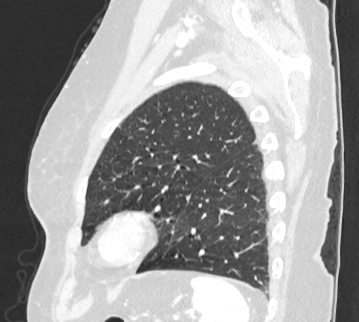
Chest CT, sagittal reformatted image, lung window (level -550, width 1400 HU).
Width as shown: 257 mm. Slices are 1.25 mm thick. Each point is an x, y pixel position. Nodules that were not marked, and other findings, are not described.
FINDINGS: There is a lesion in the lung, measuring about 0.7 x 0.3 cm. Location on the image: (190, 195).
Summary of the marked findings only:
0.7 cm lesion in the lung.